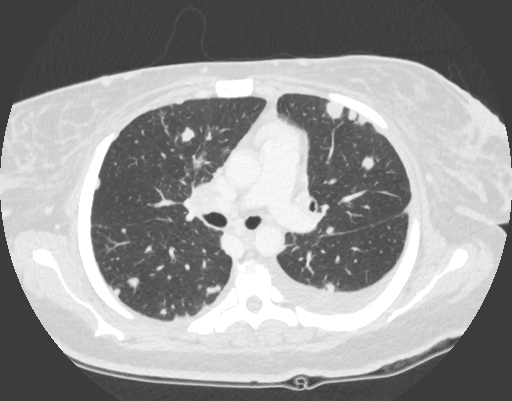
CT of the lungs, transverse slice, lung window settings.
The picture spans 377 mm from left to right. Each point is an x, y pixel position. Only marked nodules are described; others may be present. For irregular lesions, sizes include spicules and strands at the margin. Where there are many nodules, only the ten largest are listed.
Findings: At least 12 lesions are seen on this slice. (1) 10 x 9 mm nodule in the right mid lung, posteriorly, at (133, 282). (2) 15 x 7 mm irregular nodule or cluster of touching nodules in the right mid lung, posteriorly, in contact with the chest wall pleura, at (184, 317). (3) 11 x 10 mm nodule in the right mid zone, anteriorly, surrounded by aerated lung, at (187, 136). (4) Cluster of touching nodules or irregular nodule, 12 x 9 mm, in the right lung, anteriorly, at (199, 162). (5) Nodule, 7 x 4 mm, in the mid zone of the right lung, anteriorly, away from the chest wall, at (210, 137). (6) Solid nodule, 12 x 7 mm, in the right mid lung, posterior, at (211, 292). (7) Nodule, 8 x 5 mm, in the left mid zone, at (329, 232). (8) Nodule, 8 mm, in the mid zone of the left lung, posterior, at (331, 287). (9) Group of merging nodules or irregular mass, 33 x 12 mm, in the mid zone of the left lung, anterior, in contact with the chest wall pleura, at (335, 109). (10) 12 x 10 mm nodule in the left mid zone, surrounded by aerated lung, at (369, 163).
Summary: Multiple pulmonary lesions in both lungs, up to 33 mm here.